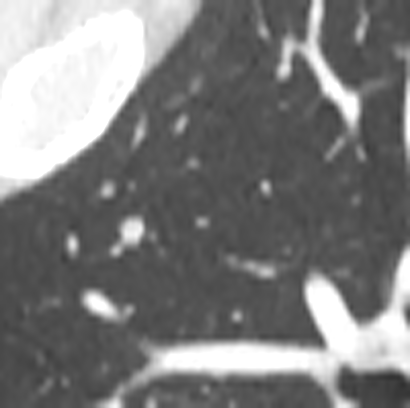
CT of the lungs, targeted sagittal reformat, lung window (level -600, width 1500 HU).
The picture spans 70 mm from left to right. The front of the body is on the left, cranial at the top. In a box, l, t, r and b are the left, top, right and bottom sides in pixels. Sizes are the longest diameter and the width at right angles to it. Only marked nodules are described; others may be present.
Description: Nodule in the lung, about 5 mm. It lies within l=120, t=219, r=146, b=247.
Conclusion: 5 mm nodule in the lung.